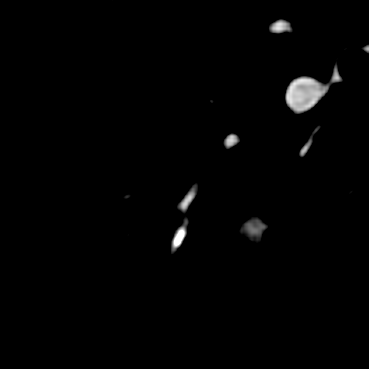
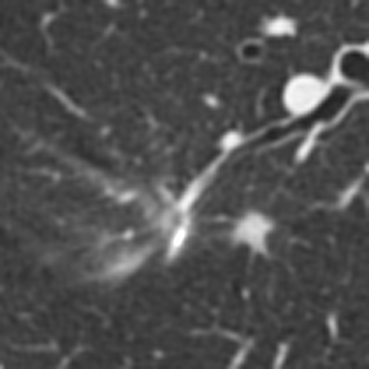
CT of the chest, axial slice, magnified, mediastinal window, then lung window.
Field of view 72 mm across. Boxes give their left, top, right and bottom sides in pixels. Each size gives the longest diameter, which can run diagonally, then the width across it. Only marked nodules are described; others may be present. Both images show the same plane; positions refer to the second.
A solid nodule is seen in the lung, surrounded by aerated lung; it measures about 0.9 x 0.8 cm on this slice. Location on the image: left=232, top=214, right=277, bottom=255.